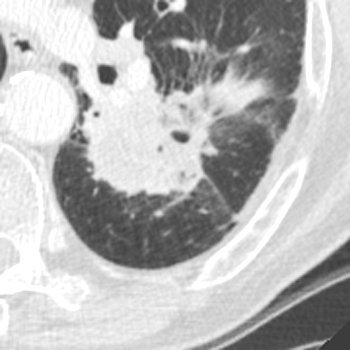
CT of the chest, targeted axial slice, lung window.
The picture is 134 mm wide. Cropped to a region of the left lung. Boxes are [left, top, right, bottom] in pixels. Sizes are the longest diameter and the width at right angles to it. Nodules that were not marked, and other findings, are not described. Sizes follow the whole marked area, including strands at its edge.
On this image: An irregular mass is seen in the left lung; it measures about 7.8 x 4.3 cm on this slice. It lies within [84, 61, 271, 197].